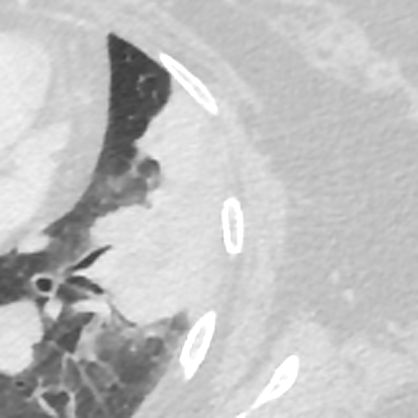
CT of the chest, targeted axial slice, lung window settings.
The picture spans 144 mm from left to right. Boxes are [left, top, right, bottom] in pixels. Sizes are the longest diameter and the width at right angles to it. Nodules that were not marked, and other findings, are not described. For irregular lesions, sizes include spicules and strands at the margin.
{"findings": "This slice shows a lobulated or irregular solid mass of about 84 by 48 mm in the lung, against the costal pleura.", "appearance": "It is of uniform soft-tissue density and hides the vessels within it.", "position": "It lies within [84, 85, 226, 327].", "impression": "84 mm solid mass in the lung."}